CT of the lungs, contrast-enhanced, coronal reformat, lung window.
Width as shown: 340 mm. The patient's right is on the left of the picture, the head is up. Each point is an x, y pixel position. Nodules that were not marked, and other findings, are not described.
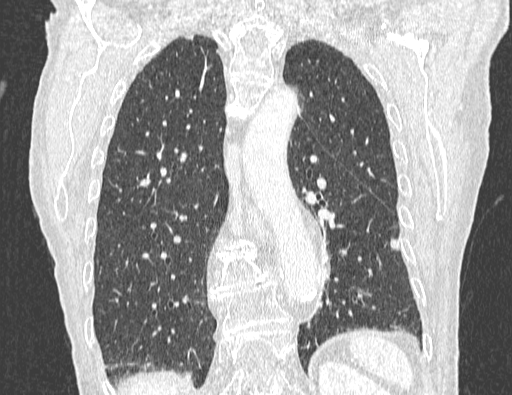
Findings: This plane shows an oval solid nodule of about 1.0 x 0.7 cm in the left lung. It is of uniform soft-tissue density and hides the vessels within it. Position: (395, 245).
Conclusion: Left lung: solid nodule, 1.0 cm.